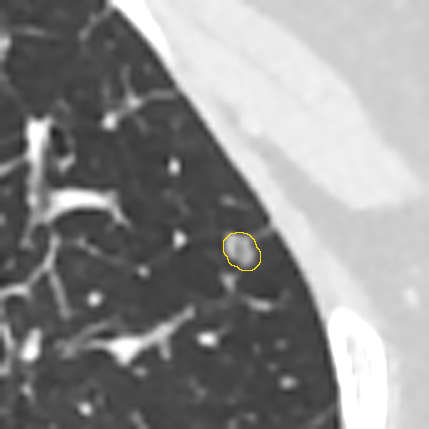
CT of the chest, enlarged axial slice, lung window settings.
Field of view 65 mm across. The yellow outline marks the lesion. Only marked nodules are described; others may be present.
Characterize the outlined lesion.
A nodule is seen in the lung; it measures about 0.6 x 0.5 cm on this slice.